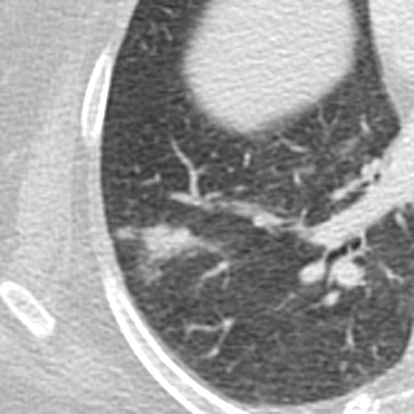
CT of the lungs, six enlarged axial slices from top to bottom, lung window (level -450, width 1500 HU).
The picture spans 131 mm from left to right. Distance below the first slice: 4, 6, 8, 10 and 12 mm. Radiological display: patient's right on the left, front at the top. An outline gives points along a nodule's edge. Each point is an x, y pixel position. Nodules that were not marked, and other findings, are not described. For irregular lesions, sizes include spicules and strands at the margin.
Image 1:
This slice shows a mass of about 2.7 x 2.0 cm in the lung. Its edge follows 193,230 160,222 138,234 123,227 119,236 130,244 141,236 149,250 139,268 150,284 163,273 157,262 196,255 187,251 203,246.
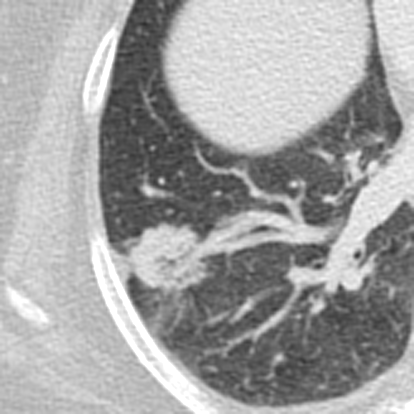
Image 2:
Mass in the lung, about 3.1 x 2.2 cm. Its edge follows 114,253 125,284 144,284 165,292 182,292 200,284 209,269 198,254 198,235 190,225 176,225 172,222 149,225 127,250.
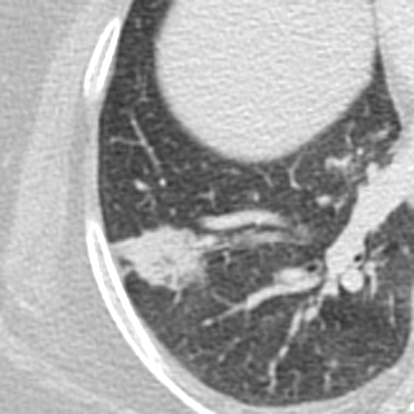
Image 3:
Mass in the lung, about 3.4 x 2.2 cm. Its edge follows 114,246 116,255 124,259 148,283 170,292 179,292 185,287 205,289 209,286 209,255 219,239 216,236 201,235 192,227 160,225.
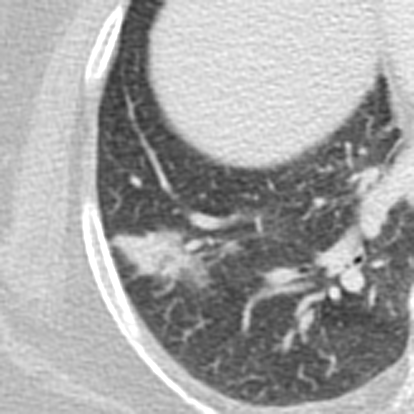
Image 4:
Mass in the lung, about 3.5 x 2.0 cm. Outline: 111,238 111,243 140,279 162,279 197,289 205,289 211,283 211,276 203,260 183,250 185,230 155,230 144,235 120,232.
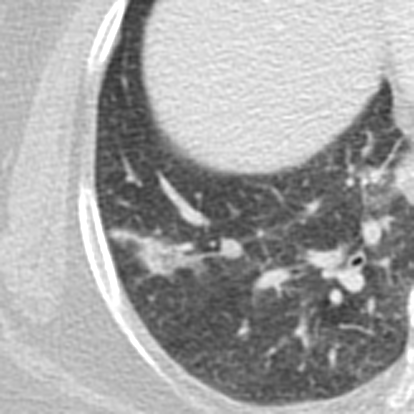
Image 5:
A mass is seen in the lung; it measures about 3.2 x 1.3 cm on this slice. Its outline runs through 114,233 116,243 139,266 162,279 172,279 180,272 188,272 196,277 210,269 203,253 185,252 169,237 137,237 122,230.
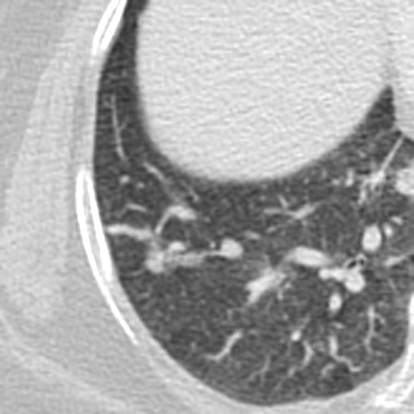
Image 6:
A mass is seen in the lung; it measures about 2.2 x 1.3 cm on this slice. Its outline runs through 139,236 144,249 144,263 152,274 181,272 192,269 203,261 203,258 195,255 173,255 158,245 155,233 150,230 143,231.
Summary: Mass in the lung, up to 3.5 cm on these images.